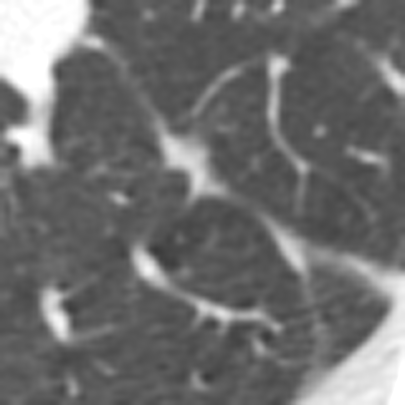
Chest CT, five magnified axial slices from top to bottom, lung window.
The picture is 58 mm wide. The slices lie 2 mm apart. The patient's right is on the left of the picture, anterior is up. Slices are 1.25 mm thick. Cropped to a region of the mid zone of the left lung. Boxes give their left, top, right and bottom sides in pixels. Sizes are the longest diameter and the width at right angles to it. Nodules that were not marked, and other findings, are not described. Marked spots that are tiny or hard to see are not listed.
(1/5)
There is a solid lung nodule in the left mid lung, measuring about 10 x 7 mm. Location on the image: left=167, top=137, right=216, bottom=191.
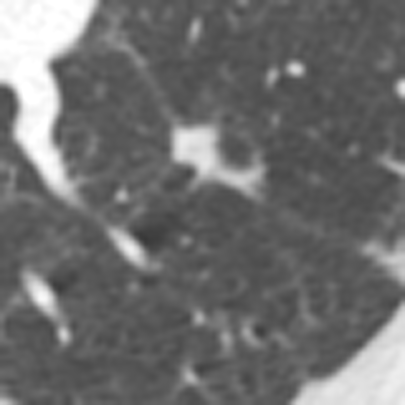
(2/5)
There is a solid lung nodule in the mid zone of the left lung, measuring about 8 mm. Location on the image: left=177, top=124, right=222, bottom=176.
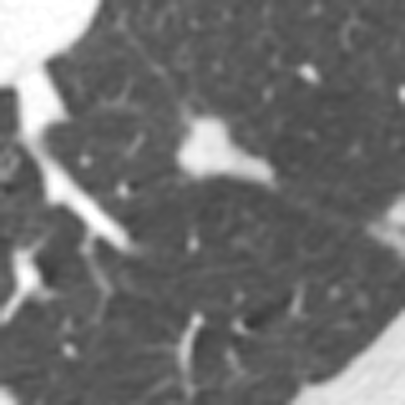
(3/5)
There is a solid lung nodule in the left mid zone, away from the chest wall, measuring about 10 x 8 mm. Location on the image: left=182, top=117, right=242, bottom=179.
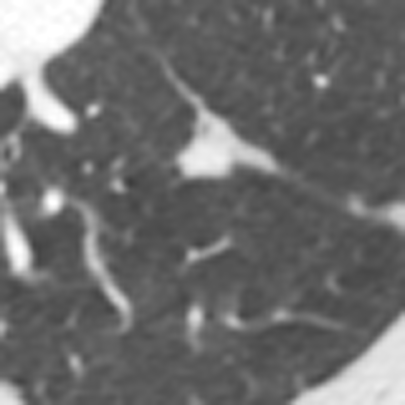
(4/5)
A solid lung nodule is seen in the left mid lung, away from the chest wall; it measures about 9 mm on this slice. Its bounding box is left=177, top=127, right=237, bottom=181.
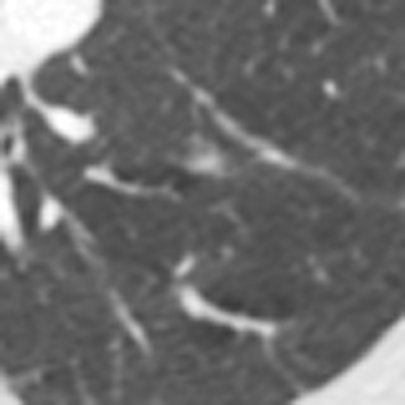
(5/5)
There is a solid lung nodule in the left mid zone, measuring about 6 mm. It is larger on the slices above. Location on the image: left=188, top=147, right=227, bottom=176.
IMPRESSION: Solid lung nodule in the left mid lung. It is 10 x 8 mm at its widest and spans 9 mm craniocaudally.